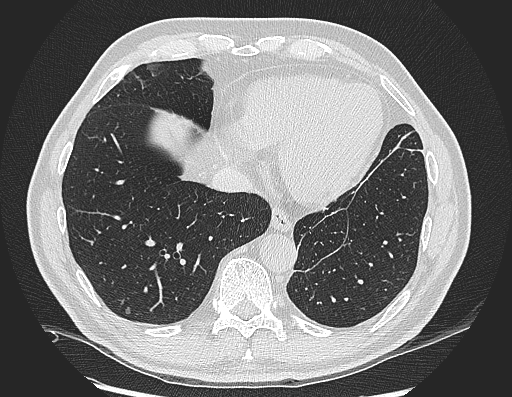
CT of the lungs, whole-chest slice followed by magnified views.
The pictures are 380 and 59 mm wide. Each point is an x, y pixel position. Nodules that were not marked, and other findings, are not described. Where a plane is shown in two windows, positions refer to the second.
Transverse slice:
There is a pulmonary nodule in the right lower lobe, posteriorly, peripheral, measuring about 6 mm. Location on the image: (128, 311).
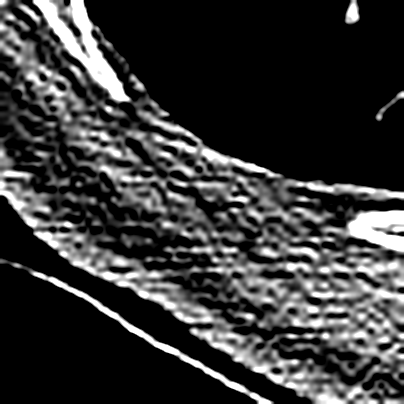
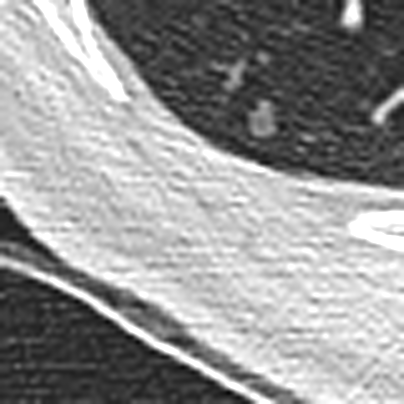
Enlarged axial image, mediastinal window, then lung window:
This slice shows a pulmonary nodule of about 6 mm in the right lower lobe, peripheral. Position: (266, 126).
Impression: Pulmonary nodule in the right lower lobe, up to 6 mm on these images.